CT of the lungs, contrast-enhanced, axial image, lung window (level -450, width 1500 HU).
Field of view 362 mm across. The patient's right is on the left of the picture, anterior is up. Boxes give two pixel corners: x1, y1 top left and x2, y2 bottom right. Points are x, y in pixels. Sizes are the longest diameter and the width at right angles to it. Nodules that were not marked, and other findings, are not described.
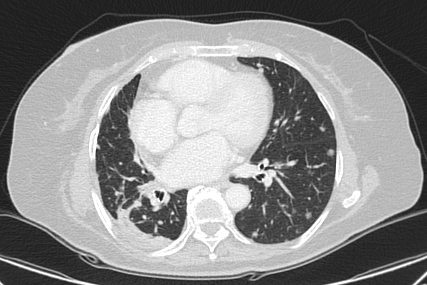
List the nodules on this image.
Six nodules are seen on this slice. (1) Nodule, 6 mm, in the left lung, posterior, close to the pleura, at (255, 234). (2) Nodule, 5 x 3 mm, in the left lung, anteriorly, within x1=257 y1=64 x2=263 y2=67. (3) Nodule, 5 mm, in the left lung, anterior, at (261, 70). (4) Nodule, 6 mm, in the left lung, posterior, peripheral, within x1=305 y1=212 x2=312 y2=219. (5) 5 x 3 mm nodule in the left lung, at (322, 129). (6) Nodule, 7 mm, in the left lung, abutting the pleura, within x1=327 y1=149 x2=334 y2=156.